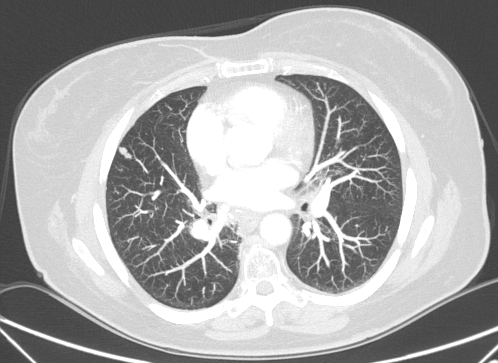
Chest CT, axial MIP over 9 mm, lung window settings.
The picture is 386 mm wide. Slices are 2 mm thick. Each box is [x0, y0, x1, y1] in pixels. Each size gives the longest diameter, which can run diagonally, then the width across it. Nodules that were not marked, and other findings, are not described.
FINDINGS: Nodule in the mid zone of the right lung, about 1.1 x 0.4 cm. Location on the image: [120, 148, 130, 158].
Conclusion: Right mid lung: nodule, 1.1 cm.